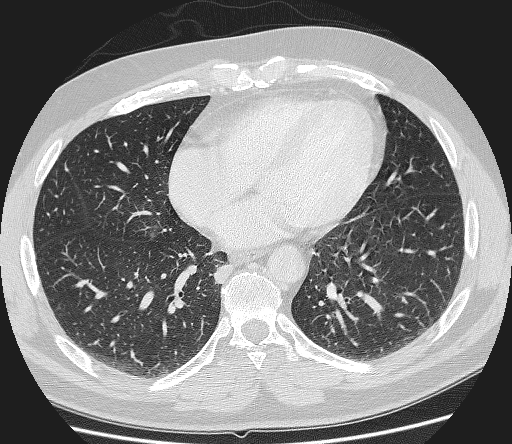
CT of the lungs with intravenous contrast, axial slice at the level of the lower lung zones, lung window.
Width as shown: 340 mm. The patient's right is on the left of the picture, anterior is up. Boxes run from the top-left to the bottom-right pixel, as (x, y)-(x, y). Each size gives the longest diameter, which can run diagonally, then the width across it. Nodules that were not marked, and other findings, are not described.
FINDINGS: There is a solid nodule in the right lower lobe, measuring about 1.6 x 1.0 cm. Location on the image: (214, 264)-(233, 283).
Impression: Right lower lobe: solid nodule, 1.6 cm.